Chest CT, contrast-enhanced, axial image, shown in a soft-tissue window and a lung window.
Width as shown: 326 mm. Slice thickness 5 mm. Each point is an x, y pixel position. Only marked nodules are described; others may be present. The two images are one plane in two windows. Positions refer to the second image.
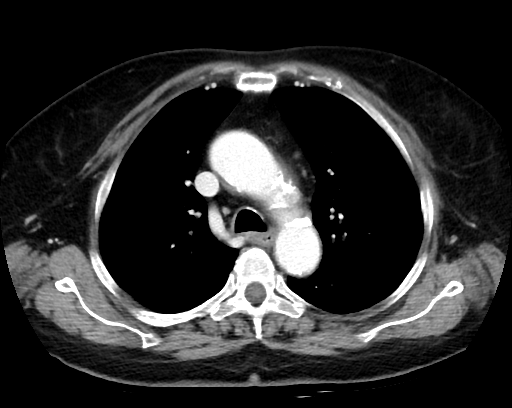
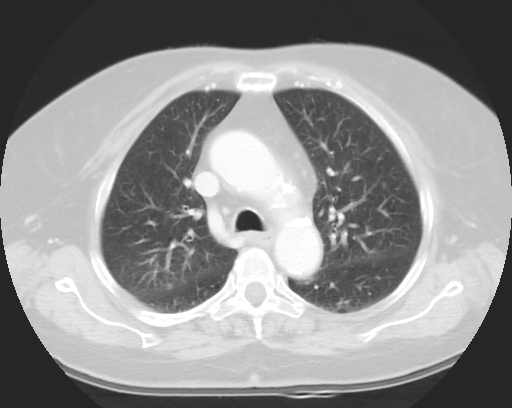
Nodule in the upper zone of the right lung, posterior, about 4 mm. Position: (169, 286).